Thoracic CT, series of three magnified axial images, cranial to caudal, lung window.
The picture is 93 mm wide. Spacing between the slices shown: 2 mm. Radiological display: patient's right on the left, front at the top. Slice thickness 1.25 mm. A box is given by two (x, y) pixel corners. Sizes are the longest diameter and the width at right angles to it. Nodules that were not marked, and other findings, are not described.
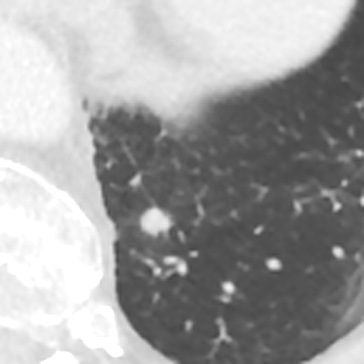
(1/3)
There is a solid nodule in the lung, measuring about 9 mm. This slice passes near its upper edge. Its bounding box is (141, 206)-(174, 236).
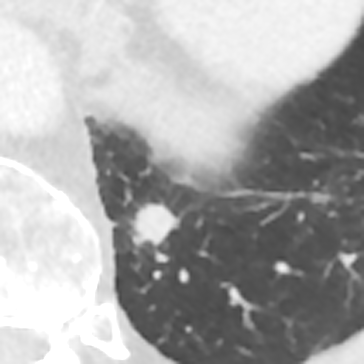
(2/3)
A solid nodule is seen in the lung; it measures about 13 x 12 mm on this slice. Location on the image: (133, 203)-(181, 247).
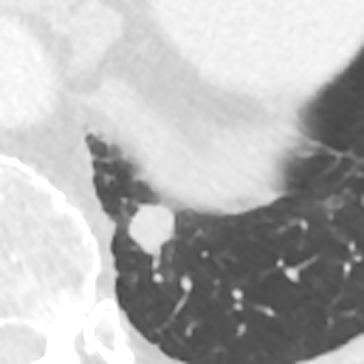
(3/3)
This slice shows a solid nodule of about 17 x 12 mm in the lung. It is of uniform soft-tissue density and hides the vessels within it. Position: (130, 204)-(174, 267).
IMPRESSION: Solid nodule in the lung, up to 17 mm on these images.